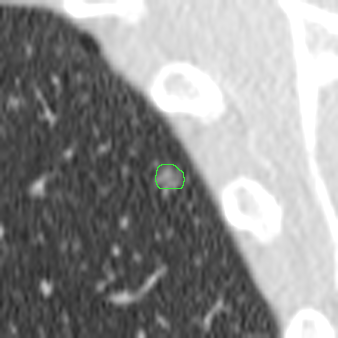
Thoracic CT, enlarged sagittal reformat, lung window.
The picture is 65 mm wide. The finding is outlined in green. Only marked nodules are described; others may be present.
This plane shows a nodule of about 5 mm in the lung.